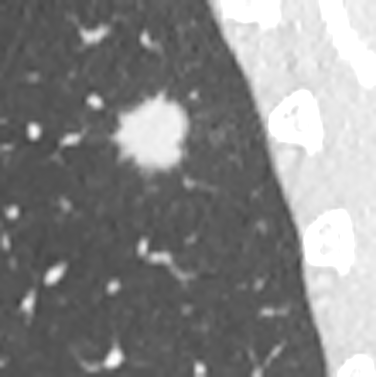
CT of the lungs, magnified sagittal reconstruction, lung window settings.
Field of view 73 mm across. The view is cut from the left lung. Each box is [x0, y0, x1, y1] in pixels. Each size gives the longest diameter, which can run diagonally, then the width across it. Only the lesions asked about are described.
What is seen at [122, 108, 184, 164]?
Solid pulmonary nodule in the left lung, about 14 by 13 mm.